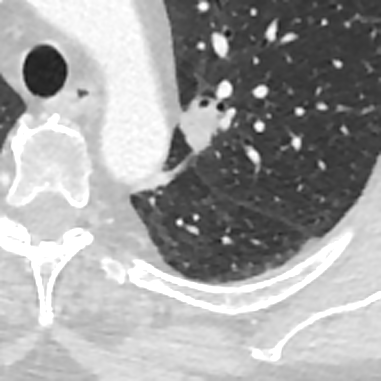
CT of the chest, targeted transverse slice, lung window (level -450, width 1500 HU).
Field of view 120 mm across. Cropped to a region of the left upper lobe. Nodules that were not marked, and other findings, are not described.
{"findings": "There is a solid lung nodule in the left upper lobe, measuring about 16 by 12 mm.", "appearance": "It is dense throughout, with no ground-glass part.", "impression": "Solid lung nodule in the left upper lobe, 16 mm."}